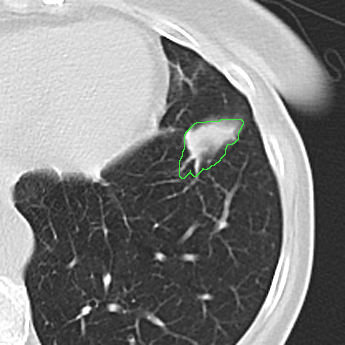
CT of the lungs, targeted axial slice, lung window.
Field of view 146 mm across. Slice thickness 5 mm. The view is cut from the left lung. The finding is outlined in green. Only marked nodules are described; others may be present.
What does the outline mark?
There is a solid lung mass in the left lung, measuring about 34 x 18 mm.